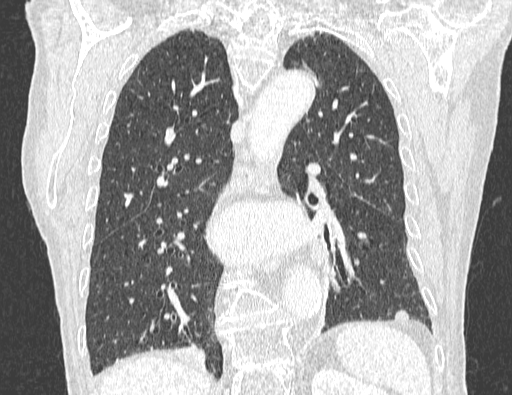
Chest CT, coronal reformatted image, lung window settings.
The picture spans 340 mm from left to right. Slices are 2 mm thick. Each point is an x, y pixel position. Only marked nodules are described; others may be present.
- Findings: There is a round solid nodule in the left lower lung, measuring about 10 by 9 mm.
- Appearance: It is dense throughout, with no ground-glass part.
- Position: (402, 315).
- Impression: 10 mm solid nodule in the left lower lung.